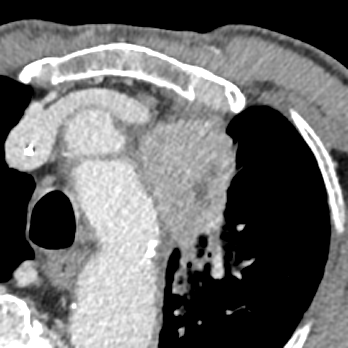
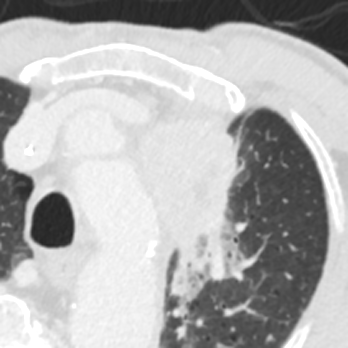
CT of the chest, one mass in several planes.
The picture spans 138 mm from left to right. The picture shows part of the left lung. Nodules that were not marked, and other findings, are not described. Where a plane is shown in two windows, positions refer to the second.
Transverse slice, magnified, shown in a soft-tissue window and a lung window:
Solid mass in the left lung, about 58 by 41 mm. It is of uniform soft-tissue density and hides the vessels within it. It is of soft-tissue attenuation, about 90 HU.
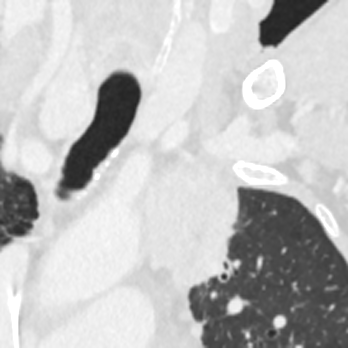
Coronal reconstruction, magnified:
At this level it is about 46 by 37 mm.
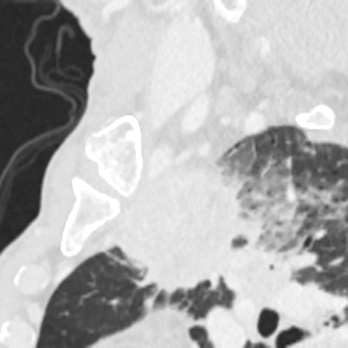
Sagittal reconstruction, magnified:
It measures about 56 by 47 mm on this plane.
IMPRESSION: Solid mass in the left lung. It measures 58 by 41 mm on its widest slice and 44 mm from top to bottom, volume about 42 mL. A lung mass over 3 cm is treated as cancer until proven otherwise and usually needs PET/CT and tissue sampling.